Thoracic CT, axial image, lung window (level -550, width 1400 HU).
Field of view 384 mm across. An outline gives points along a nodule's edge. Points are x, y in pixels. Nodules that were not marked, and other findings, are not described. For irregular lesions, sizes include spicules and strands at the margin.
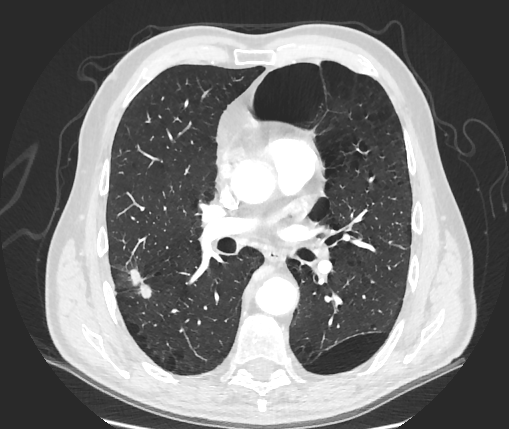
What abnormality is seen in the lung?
This slice shows a cluster of touching nodules or irregular nodule of about 26 by 9 mm in the right mid lung.
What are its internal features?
It is of uniform soft-tissue density and hides the vessels within it.
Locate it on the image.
Its edge follows 132,269 129,273 133,284 136,286 140,283 142,295 146,298 150,298 151,291 149,287 142,282 137,270.